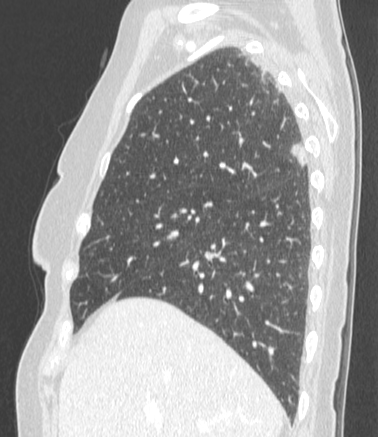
CT of the lungs with intravenous contrast, sagittal reformatted image, lung window.
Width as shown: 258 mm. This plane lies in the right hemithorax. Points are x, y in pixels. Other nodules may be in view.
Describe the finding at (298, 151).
Solid lung nodule in the right lung, posterior, about 1.8 x 1.0 cm. It is of uniform soft-tissue density and hides the vessels within it.